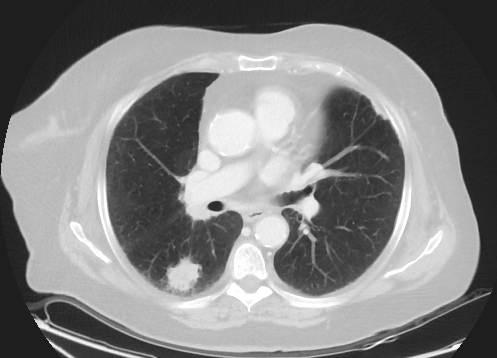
Chest CT, contrast-enhanced, an overview slice, then enlarged views.
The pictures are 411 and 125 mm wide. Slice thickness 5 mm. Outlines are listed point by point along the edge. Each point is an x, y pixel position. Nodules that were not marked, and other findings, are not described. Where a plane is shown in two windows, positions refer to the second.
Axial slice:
There is a solid mass in the right mid zone, posteriorly, measuring about 32 x 28 mm. Its edge follows (190, 255) (180, 257) (174, 265) (168, 268) (166, 272) (167, 281) (174, 288) (187, 290) (195, 286) (198, 281) (198, 276) (202, 270) (202, 266) (195, 263) (191, 259).
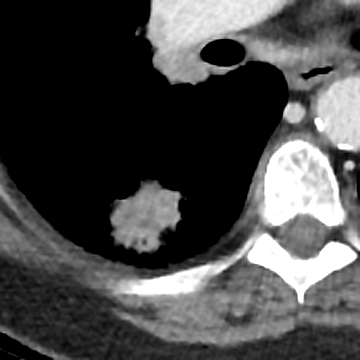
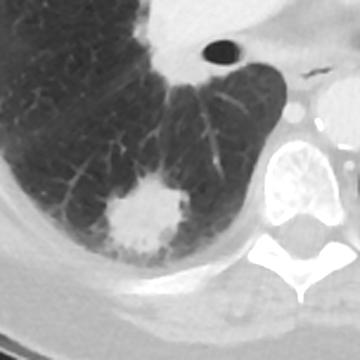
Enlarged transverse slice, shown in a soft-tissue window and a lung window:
A solid mass is seen in the mid zone of the right lung; it measures about 32 x 28 mm on this slice. Outline: (161, 168) (138, 173) (125, 191) (109, 200) (104, 210) (109, 235) (125, 248) (142, 252) (162, 250) (173, 243) (181, 231) (181, 220) (191, 204) (191, 195) (171, 185).
Conclusion: Solid mass in the right mid zone, up to 32 mm on these images.